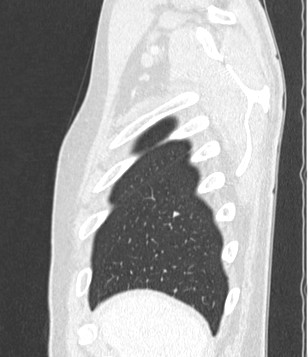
CT of the chest with intravenous contrast, sagittal reconstruction, lung window settings.
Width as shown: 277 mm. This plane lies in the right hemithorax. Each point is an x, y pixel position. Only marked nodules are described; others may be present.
Findings: A nodule is seen in the right lung; it measures about 7 mm on this plane. Location on the image: (176, 213).
IMPRESSION: 7 mm nodule in the right lung.